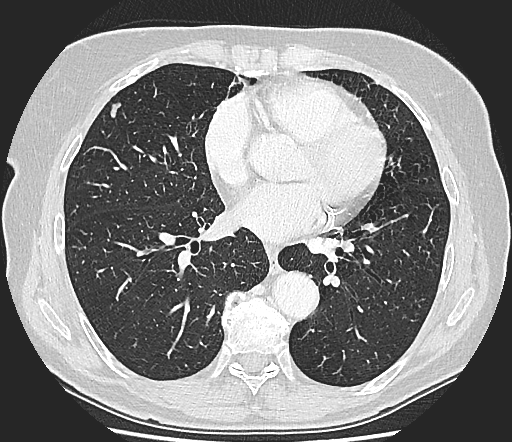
CT of the lungs, whole-chest slice followed by magnified views.
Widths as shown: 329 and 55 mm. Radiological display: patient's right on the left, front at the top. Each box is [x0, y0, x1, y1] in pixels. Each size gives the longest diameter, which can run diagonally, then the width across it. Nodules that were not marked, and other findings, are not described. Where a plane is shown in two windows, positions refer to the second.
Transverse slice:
Cluster of touching nodules or irregular nodule in the right lung, anteriorly, close to the pleura, about 10 x 6 mm. Position: [112, 104, 122, 117].
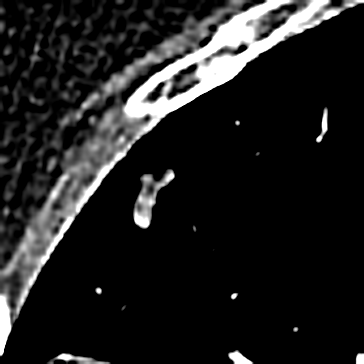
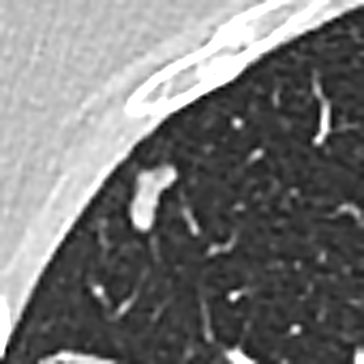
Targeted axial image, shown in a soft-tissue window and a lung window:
A cluster of touching nodules or irregular nodule is seen in the right lung, close to the pleura; it measures about 10 x 6 mm on this slice. Position: [137, 171, 182, 230].
IMPRESSION: Solid lung nodule in the right lung, up to 10 mm on these images.